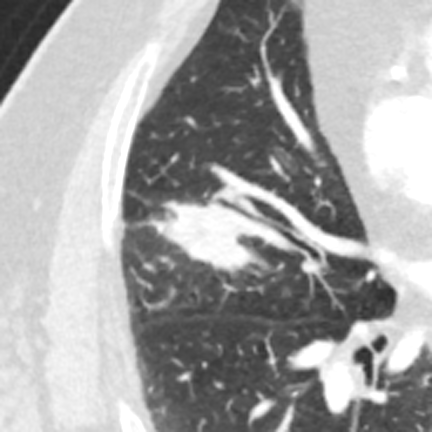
Thoracic CT, enlarged axial image, lung window.
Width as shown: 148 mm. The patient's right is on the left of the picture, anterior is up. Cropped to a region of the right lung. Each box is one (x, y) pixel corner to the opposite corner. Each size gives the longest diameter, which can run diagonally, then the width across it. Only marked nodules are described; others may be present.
- Findings: Solid lung mass in the right lung, subpleural, about 3.3 x 1.7 cm.
- Appearance: It is of uniform soft-tissue density and hides the vessels within it.
- Position: Its bounding box is (162, 204) to (250, 267).
- Impression: Right lung: solid lung mass, 3.3 cm.